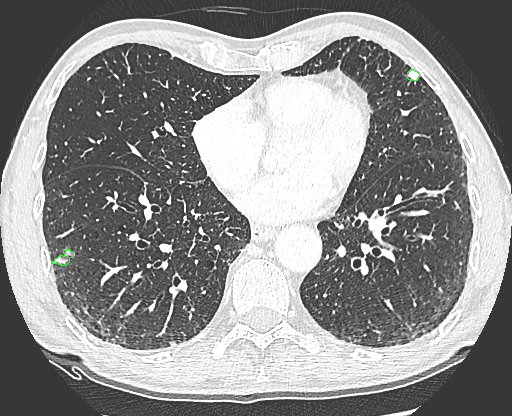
CT of the lungs, contrast-enhanced, axial slice, lung window settings.
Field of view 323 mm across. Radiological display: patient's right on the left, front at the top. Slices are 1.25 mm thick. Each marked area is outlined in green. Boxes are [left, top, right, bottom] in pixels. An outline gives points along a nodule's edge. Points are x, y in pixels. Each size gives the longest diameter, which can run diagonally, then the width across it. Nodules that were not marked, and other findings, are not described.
- Findings: Two nodules are seen on this slice. (1) Solid nodule, 13 by 8 mm, in the right lower lobe, outline 72,254 69,250 64,251 65,256 60,256 53,262 65,264 68,261 68,257 72,256. (2) 7 mm solid nodule in the left lung, anterior, against the costal pleura, within [408, 70, 418, 79].
- Impression: Multiple pulmonary nodules in both lungs, up to 13 mm here.